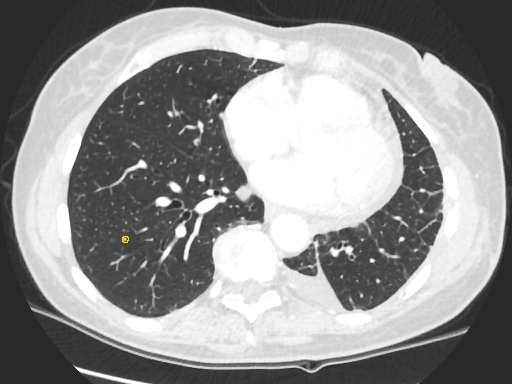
CT of the lungs, contrast-enhanced, axial slice, lung window.
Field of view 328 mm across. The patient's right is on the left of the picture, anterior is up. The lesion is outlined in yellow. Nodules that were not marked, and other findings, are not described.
- Findings: There is a nodule in the right lower zone, surrounded by aerated lung, measuring about 3 mm.
- Impression: Nodule in the right lower lung, 3 mm.